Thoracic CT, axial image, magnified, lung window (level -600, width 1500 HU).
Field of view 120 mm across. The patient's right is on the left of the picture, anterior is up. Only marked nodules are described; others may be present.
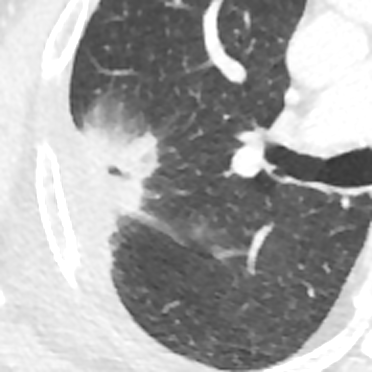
Solid mass in the lung, in contact with the chest wall pleura, about 56 x 26 mm.